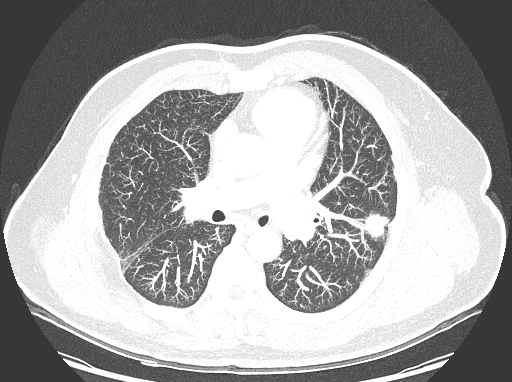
CT of the lungs with intravenous contrast, axial MIP over 11 mm, lung window.
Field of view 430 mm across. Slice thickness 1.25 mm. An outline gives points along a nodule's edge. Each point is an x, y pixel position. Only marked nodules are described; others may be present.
Findings: Solid nodule in the left mid zone, about 23 by 23 mm. Its outline runs through 371,213 365,221 365,229 371,236 380,238 384,235 384,227 390,222 390,218 386,216 382,217 380,214 377,215 375,213.
Summary: Solid nodule in the left mid lung, 23 mm.